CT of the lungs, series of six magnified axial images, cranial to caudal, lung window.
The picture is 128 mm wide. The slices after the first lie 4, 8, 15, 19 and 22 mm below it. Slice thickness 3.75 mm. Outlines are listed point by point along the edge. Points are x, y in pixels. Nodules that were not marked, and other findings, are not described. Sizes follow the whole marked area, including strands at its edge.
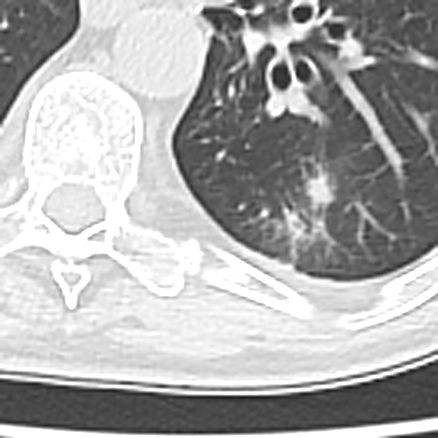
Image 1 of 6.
There are two pulmonary nodules on this slice. (1) 0.8 x 0.6 cm solid nodule, outline (290, 216) (289, 230) (297, 238) (304, 237) (307, 223) (297, 216). (2) 0.9 x 0.9 cm solid nodule, outline (317, 176) (309, 183) (312, 203) (328, 205) (334, 200) (334, 191) (326, 176).
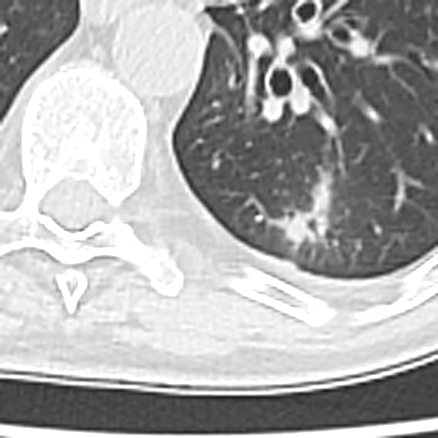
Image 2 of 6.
A solid nodule is seen in the lung; it measures about 2.4 x 0.9 cm on this slice. Its edge follows (333, 173) (326, 173) (315, 188) (315, 207) (294, 219) (289, 227) (289, 237) (301, 248) (308, 230) (331, 209) (328, 193) (334, 180).
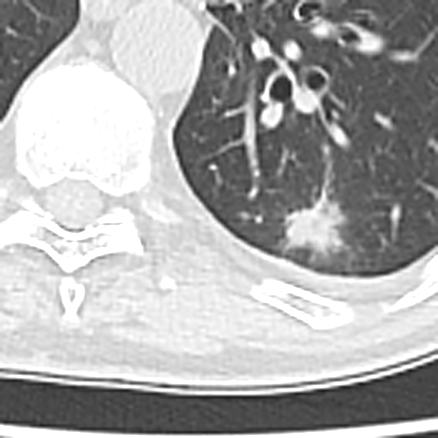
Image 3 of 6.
There is a solid nodule in the lung, measuring about 2.0 x 1.4 cm. Its edge follows (340, 204) (323, 212) (305, 212) (296, 216) (289, 223) (289, 247) (299, 254) (330, 251) (337, 244) (337, 236) (344, 223).
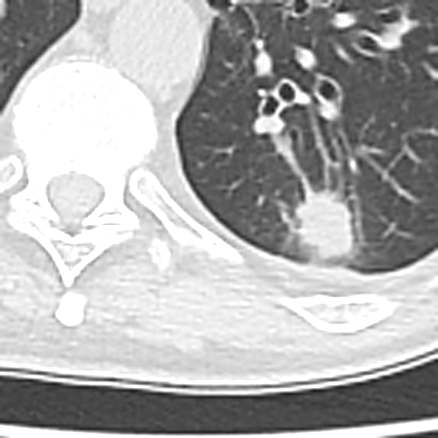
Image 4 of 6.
This slice shows a solid nodule of about 2.1 x 1.8 cm in the lung. Its outline runs through (296, 206) (302, 224) (302, 240) (310, 251) (321, 258) (342, 258) (350, 254) (354, 246) (354, 217) (346, 203) (340, 202) (336, 196) (313, 196).
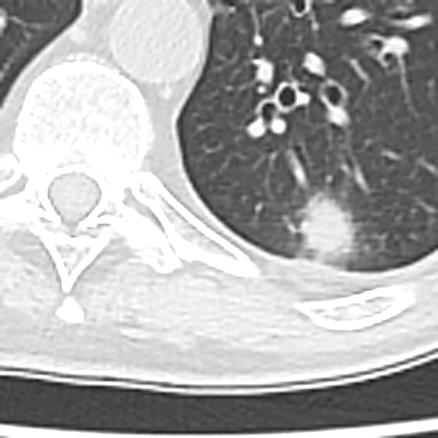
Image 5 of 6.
Solid nodule in the lung, about 1.8 x 1.5 cm. Its outline runs through (320, 196) (302, 221) (305, 242) (313, 254) (346, 251) (353, 231) (347, 213) (330, 196).
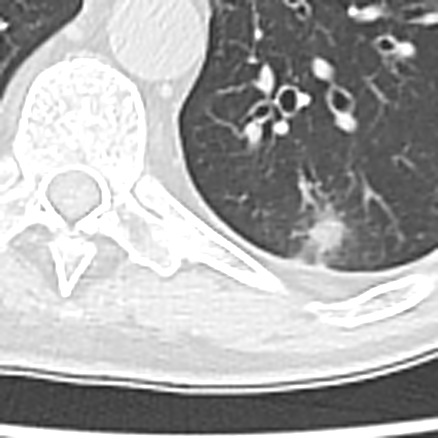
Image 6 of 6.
Solid nodule in the lung, about 1.2 x 1.0 cm. Outline: (319, 223) (312, 230) (312, 246) (316, 254) (336, 251) (347, 237) (346, 225) (341, 222).
Impression: These slices show multiple nodules.